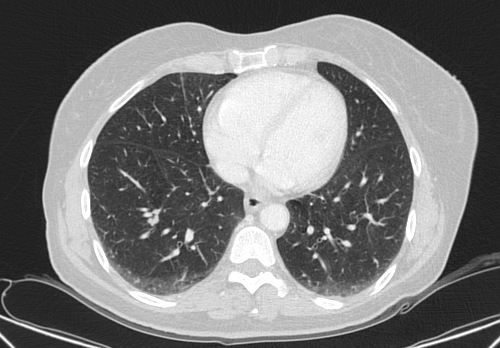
CT of the lungs, axial image, lung window settings.
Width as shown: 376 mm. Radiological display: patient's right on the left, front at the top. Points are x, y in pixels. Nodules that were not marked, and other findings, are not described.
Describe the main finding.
This slice shows a solid nodule of about 8 by 5 mm in the right lung.
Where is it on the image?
Position: (155, 221).